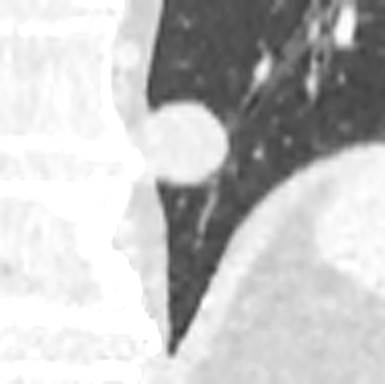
Chest CT, coronal reconstruction, magnified, lung window settings.
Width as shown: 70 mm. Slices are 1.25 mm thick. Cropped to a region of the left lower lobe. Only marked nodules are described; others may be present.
- Findings: A rounded solid lung nodule is seen in the left lower lobe; it measures about 1.7 x 1.5 cm on this plane.
- Appearance: It is of uniform soft-tissue density and hides the vessels within it.
- Impression: 1.7 cm solid lung nodule in the left lower lobe.